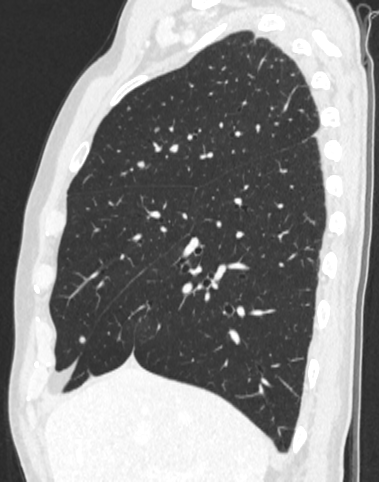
CT of the chest with intravenous contrast, sagittal reconstruction, lung window (level -550, width 1400 HU).
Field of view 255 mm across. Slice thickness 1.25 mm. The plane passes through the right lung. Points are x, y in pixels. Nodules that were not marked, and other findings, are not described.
On this image: Two nodules are seen on this plane. (1) Nodule, 4 mm, in the right lower lung, anteriorly, at (82, 340). (2) 3 mm nodule in the right upper zone, anterior, at (141, 164).
IMPRESSION: Multiple pulmonary nodules, up to 4 mm here.